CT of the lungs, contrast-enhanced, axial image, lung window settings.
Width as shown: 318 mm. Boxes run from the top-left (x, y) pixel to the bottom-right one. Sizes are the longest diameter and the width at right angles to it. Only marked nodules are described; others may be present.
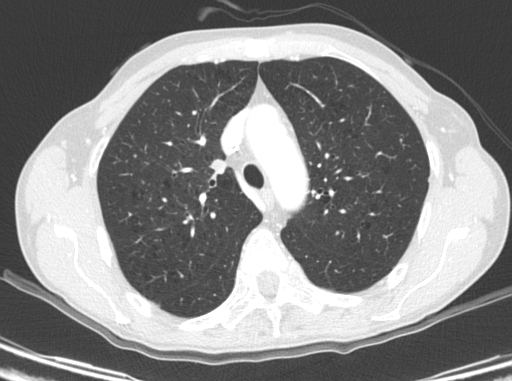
{"findings": "This slice shows a solid lung nodule of about 1.3 x 0.8 cm in the right upper zone.", "position": "(212, 160) to (227, 180)."}